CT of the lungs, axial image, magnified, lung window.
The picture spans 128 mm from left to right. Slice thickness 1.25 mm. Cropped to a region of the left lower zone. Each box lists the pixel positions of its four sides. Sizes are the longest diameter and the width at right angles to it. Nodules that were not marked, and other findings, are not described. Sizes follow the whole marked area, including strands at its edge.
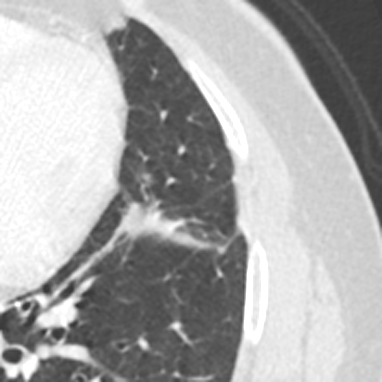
On this image: This slice shows a group of merging nodules or irregular mass of about 34 x 13 mm in the left lower zone. Its bounding box is left=117, top=204, right=215, bottom=251.